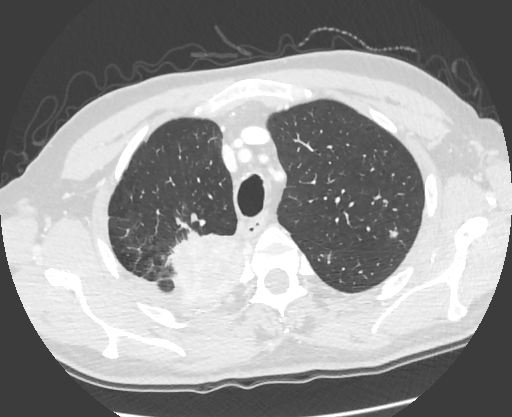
CT of the chest, seven axial slices from top to bottom, lung window.
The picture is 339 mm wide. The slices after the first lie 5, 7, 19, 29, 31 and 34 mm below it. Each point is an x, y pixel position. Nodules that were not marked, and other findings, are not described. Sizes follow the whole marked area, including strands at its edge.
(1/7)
This slice shows two pulmonary lesions. (1) Solid mass, 57 x 46 mm, in the right upper lung, posteriorly, at (205, 267). (2) 6 mm lung nodule in the left upper lung, close to the pleura, at (394, 234).
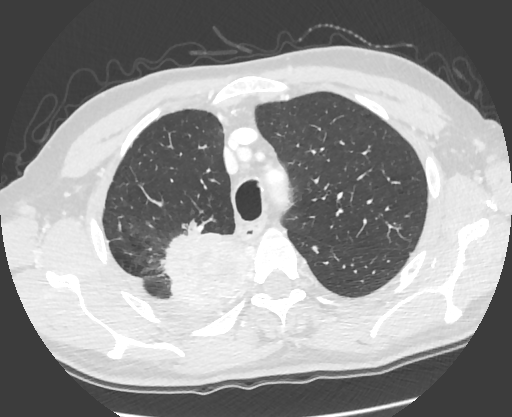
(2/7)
There are two pulmonary lesions on this slice. (1) 56 x 55 mm solid mass in the right upper lung, posteriorly, at (204, 270). (2) 4 mm lung nodule in the upper zone of the left lung, posteriorly, at (315, 249).
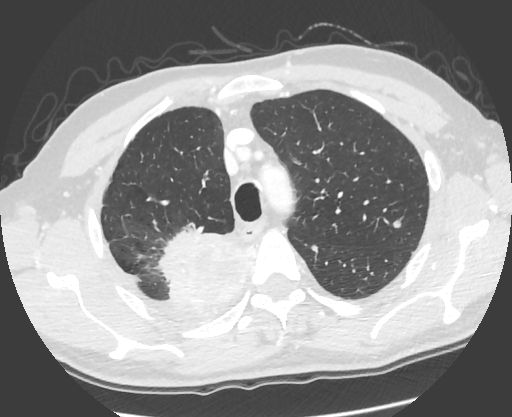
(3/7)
Three lesions are seen on this slice. (1) 60 x 55 mm solid mass in the upper zone of the right lung, posteriorly, at (204, 270). (2) 5 mm lung nodule in the left upper lung, posterior, at (314, 248). (3) Lung nodule, 6 mm, in the left upper zone, surrounded by aerated lung, at (396, 224).
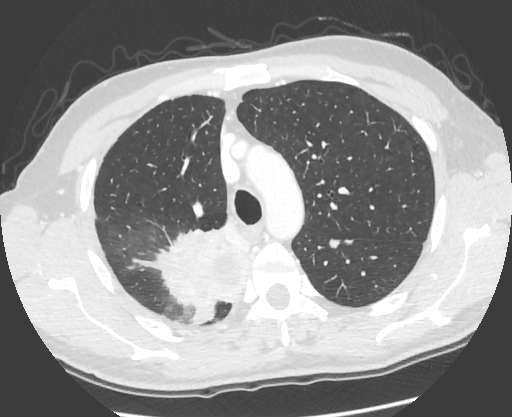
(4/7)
There are two pulmonary lesions on this slice. (1) 74 x 62 mm solid mass in the right upper lung, posteriorly, at (201, 270). (2) 6 mm lung nodule in the left upper zone, away from the chest wall, at (334, 244).
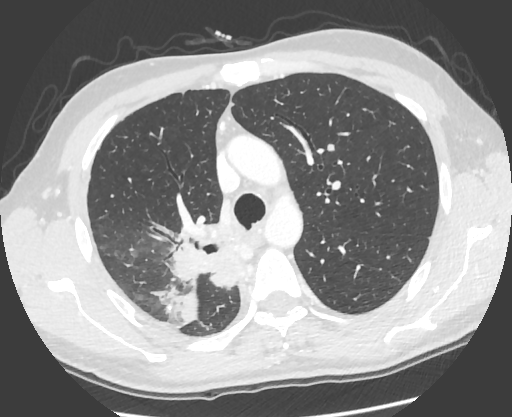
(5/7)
This slice shows at least three lesions. (1) 28 x 26 mm irregular nodule or cluster of touching nodules in the upper zone of the right lung, posterior, at (183, 308). (2) Solid mass, 50 x 36 mm, in the right upper zone, posterior, at (221, 261). (3) Lung nodule, 6 mm, in the left upper zone, away from the chest wall, at (330, 147).
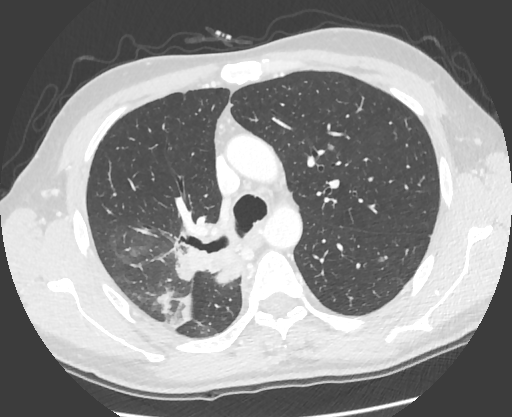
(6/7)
This slice shows at least two lesions. (1) 45 x 26 mm irregular mass or group of merging nodules in the right upper lung, posterior, at (223, 265). (2) Lung nodule, 3 mm, in the left upper zone, at (331, 147).
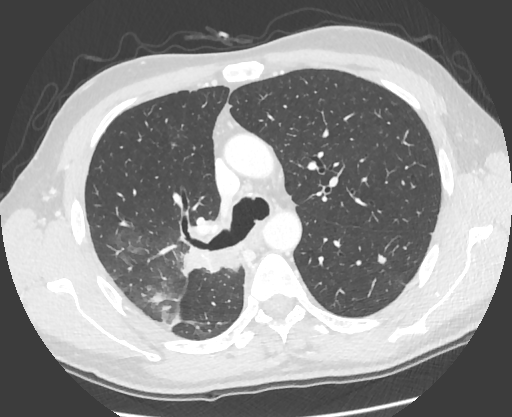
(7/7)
At least two lesions are seen on this slice. (1) 39 x 21 mm group of merging nodules or irregular mass in the upper zone of the right lung, posteriorly, at (213, 260). (2) 6 x 4 mm lung nodule in the left upper zone, posteriorly, surrounded by aerated lung, at (381, 259).
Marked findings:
These slices show multiple lesions in both lungs.